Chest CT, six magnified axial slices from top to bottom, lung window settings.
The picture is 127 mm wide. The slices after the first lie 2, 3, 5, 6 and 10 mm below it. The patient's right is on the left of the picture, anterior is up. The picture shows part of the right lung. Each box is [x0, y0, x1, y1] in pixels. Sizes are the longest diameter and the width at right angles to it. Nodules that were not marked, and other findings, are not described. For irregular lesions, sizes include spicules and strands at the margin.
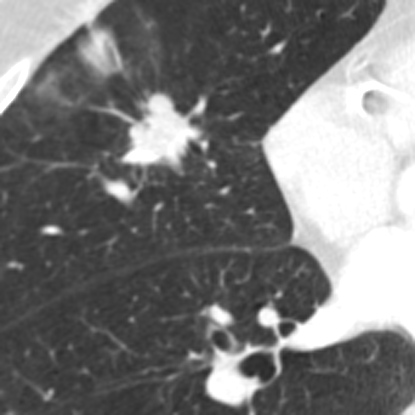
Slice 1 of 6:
Solid lung nodule in the right lung, away from the chest wall, about 23 by 20 mm. It is dense throughout, with no ground-glass part. Location on the image: [125, 97, 195, 162].
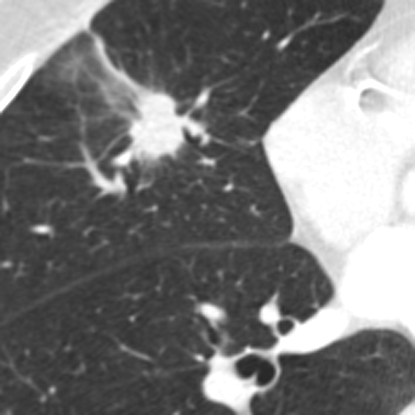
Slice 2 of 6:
It measures about 21 by 18 mm on this slice. Position: [131, 95, 200, 154].
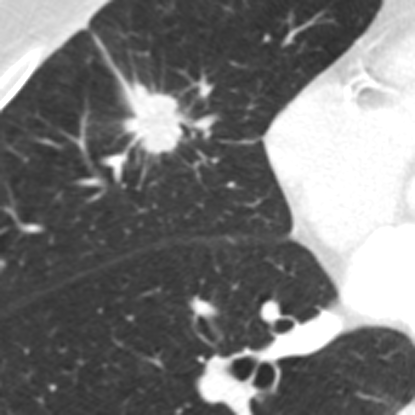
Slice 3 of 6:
About 20 by 16 mm here. Location on the image: [133, 92, 179, 154].
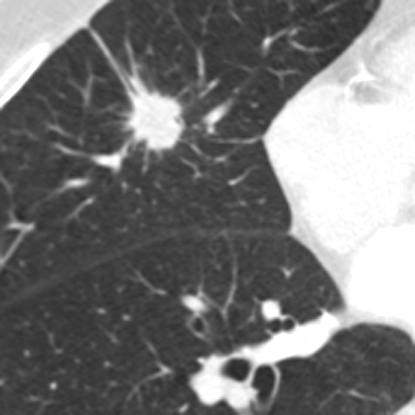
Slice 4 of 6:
The lung nodule measures about 19 by 15 mm here. It lies within [133, 95, 181, 152].
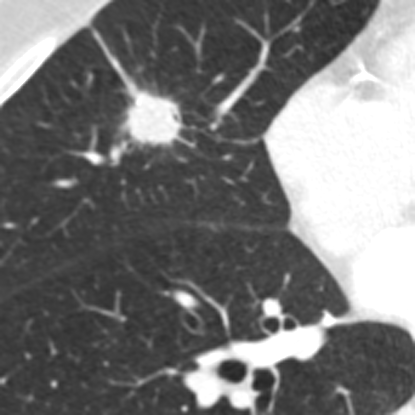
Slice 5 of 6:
At this level it is about 17 by 17 mm. Position: [129, 95, 179, 145].
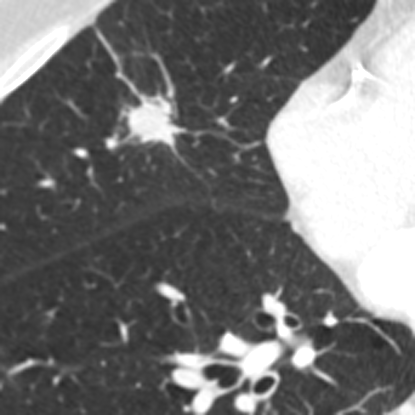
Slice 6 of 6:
It measures about 15 by 13 mm on this slice. It lies within [131, 97, 174, 142].
Summary: Solid lung nodule in the right lung, up to 23 mm on these images.